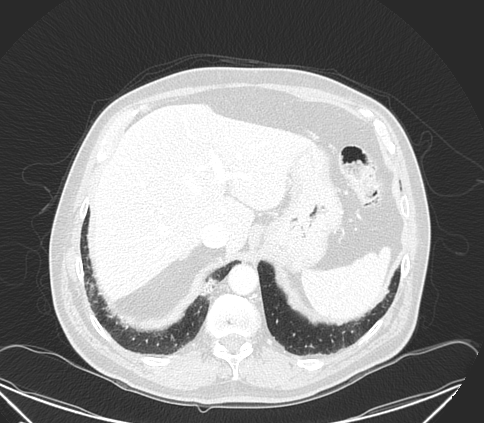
Chest CT, axial slice, lung window (level -550, width 1400 HU).
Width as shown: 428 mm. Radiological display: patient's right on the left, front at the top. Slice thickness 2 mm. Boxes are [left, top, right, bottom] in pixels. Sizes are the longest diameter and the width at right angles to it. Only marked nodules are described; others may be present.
There is a solid pulmonary nodule in the right lower lobe, measuring about 18 by 11 mm. It lies within [201, 279, 216, 296].